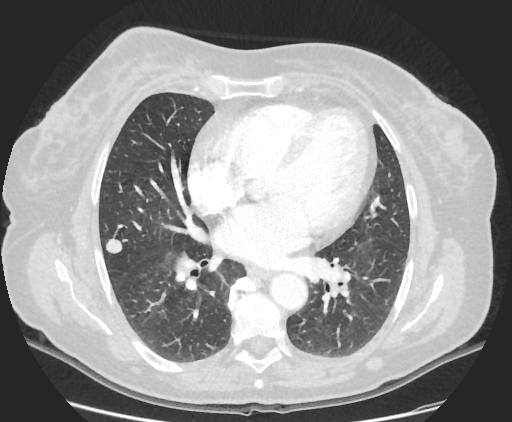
Chest CT, contrast-enhanced, axial slice, lung window settings.
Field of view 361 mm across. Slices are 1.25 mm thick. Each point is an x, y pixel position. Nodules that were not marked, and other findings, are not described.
Findings: A pulmonary nodule is seen in the right lung, peripheral; it measures about 12 by 12 mm on this slice. It lies about 3 mm from the chest wall pleura. Position: (114, 247).
IMPRESSION: Right lung: pulmonary nodule, 12 mm.